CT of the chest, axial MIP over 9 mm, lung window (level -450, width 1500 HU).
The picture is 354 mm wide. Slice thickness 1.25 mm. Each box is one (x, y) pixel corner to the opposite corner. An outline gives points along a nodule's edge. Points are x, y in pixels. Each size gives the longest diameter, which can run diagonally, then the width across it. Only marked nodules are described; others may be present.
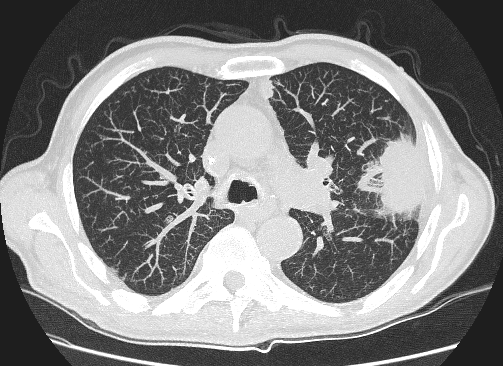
{"findings": "Two lesions are seen on this projection. (1) Solid nodule, 17 by 11 mm, anteriorly, within (260, 75) to (274, 99). (2) 62 by 39 mm solid mass in the left lung, outline 399,132 394,142 387,142 377,169 383,184 378,190 383,204 379,213 407,214 408,220 424,198 429,166 425,145 420,140 414,144 410,134.", "impression": "Two pulmonary lesions, the largest 62 mm on this projection."}